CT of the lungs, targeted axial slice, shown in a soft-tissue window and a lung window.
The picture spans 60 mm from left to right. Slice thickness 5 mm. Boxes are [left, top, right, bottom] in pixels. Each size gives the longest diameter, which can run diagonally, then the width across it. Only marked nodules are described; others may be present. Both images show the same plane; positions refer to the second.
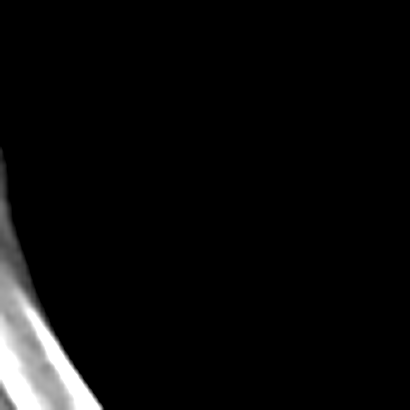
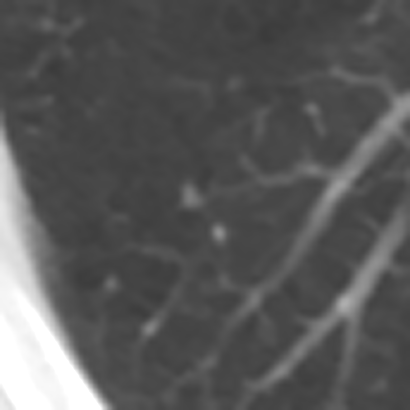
On this image: Nodule in the lung, surrounded by aerated lung, about 0.5 x 0.4 cm. Location on the image: [177, 181, 204, 214].
Impression: Nodule in the lung, mean diameter 0.4 cm.